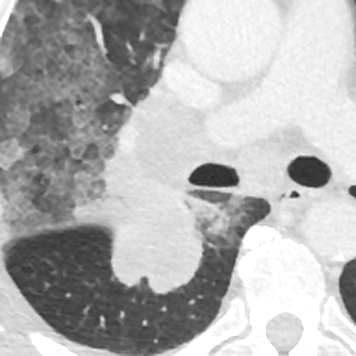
Thoracic CT, magnified axial image, lung window settings.
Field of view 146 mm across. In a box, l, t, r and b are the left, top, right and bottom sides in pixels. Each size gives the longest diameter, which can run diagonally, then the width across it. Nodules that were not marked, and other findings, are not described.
On this image: There is a solid mass in the lung, against the mediastinum or hilum, measuring about 40 by 36 mm. Its bounding box is l=113, t=204, r=199, b=294.
Summary: Solid mass in the lung, 40 mm.